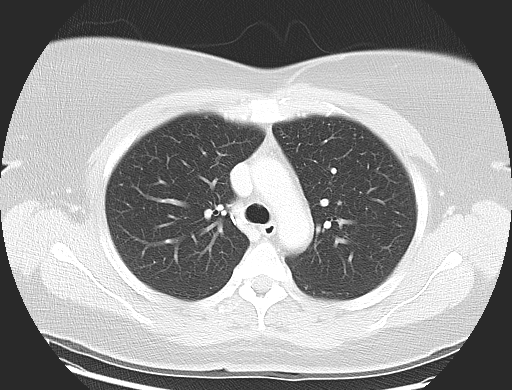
Thoracic CT, six axial slices from top to bottom, lung window settings.
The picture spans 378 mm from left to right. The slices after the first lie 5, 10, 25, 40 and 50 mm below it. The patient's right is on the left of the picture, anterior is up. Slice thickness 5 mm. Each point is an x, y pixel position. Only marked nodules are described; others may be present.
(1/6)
This slice shows a pulmonary nodule of about 0.4 x 0.3 cm in the right upper zone, anteriorly, subpleural. It lies at (206, 116).
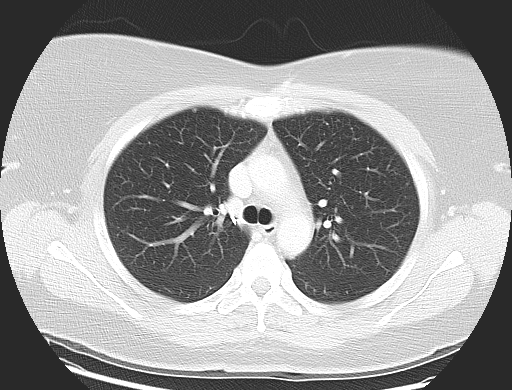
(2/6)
A pulmonary nodule is seen in the right lung, anterior, abutting the pleura; it measures about 0.4 x 0.4 cm on this slice. It lies at (195, 109).
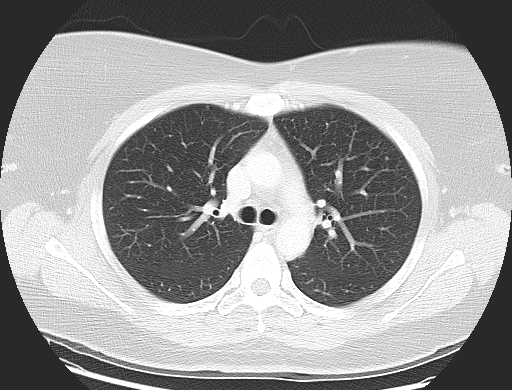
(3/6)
There is a pulmonary nodule in the left lung, anterior, peripheral, measuring about 0.4 x 0.3 cm. It lies at (386, 158).
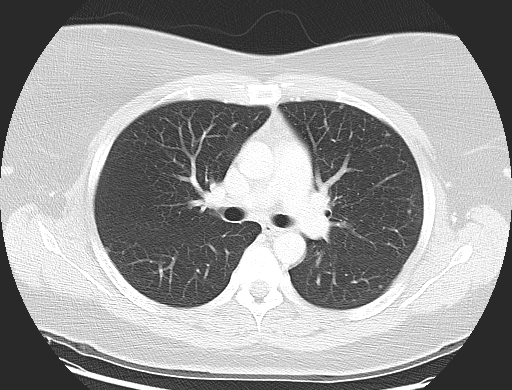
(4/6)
Five nodules are seen on this slice. (1) 0.5 x 0.4 cm pulmonary nodule in the left mid lung, anterior, abutting the pleura, at (342, 107). (2) 0.3 x 0.2 cm pulmonary nodule in the left mid zone, anterior, abutting the pleura, at (372, 119). (3) Pulmonary nodule, 0.3 x 0.3 cm, in the left mid lung, posterior, close to the pleura, at (380, 287). (4) Pulmonary nodule, 0.4 x 0.3 cm, in the left mid zone, anteriorly, at (388, 134). (5) 0.3 x 0.3 cm pulmonary nodule in the left mid zone, subpleural, at (410, 212).
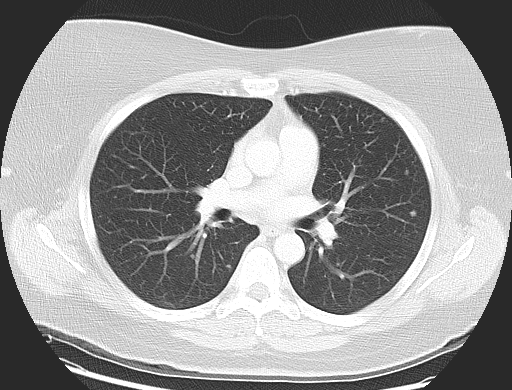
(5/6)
There are two pulmonary nodules on this slice. (1) Pulmonary nodule, 0.5 x 0.4 cm, in the left mid lung, close to the pleura, at (407, 172). (2) 0.5 x 0.4 cm pulmonary nodule in the mid zone of the left lung, close to the pleura, at (413, 214).
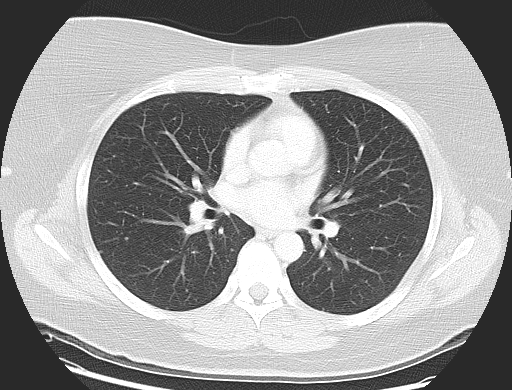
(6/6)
There are two pulmonary nodules on this slice. (1) Pulmonary nodule, 0.4 x 0.4 cm, in the mid zone of the right lung, surrounded by aerated lung, at (126, 239). (2) Pulmonary nodule, 0.4 x 0.3 cm, in the mid zone of the right lung, posterior, at (232, 249).
Impression: These slices show multiple nodules in both lungs.